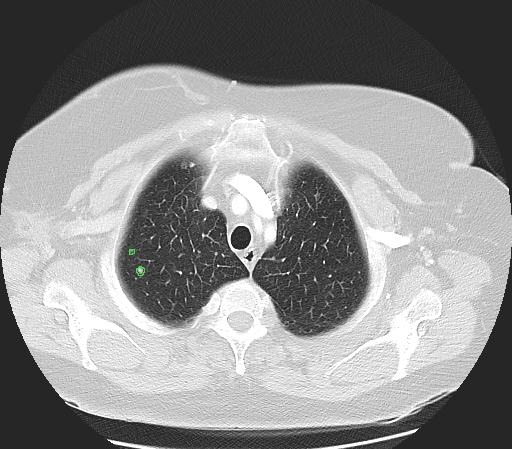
Chest CT with intravenous contrast, axial slice, lung window.
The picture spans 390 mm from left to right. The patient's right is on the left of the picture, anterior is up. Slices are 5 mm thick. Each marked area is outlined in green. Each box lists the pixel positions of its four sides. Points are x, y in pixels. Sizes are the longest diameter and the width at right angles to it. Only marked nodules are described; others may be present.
This slice shows two pulmonary nodules. (1) Nodule, 3 mm, in the apical zone of the right lung, at (131, 251). (2) Nodule, 6 mm, in the right apical zone, within left=137, top=267, right=143, bottom=274.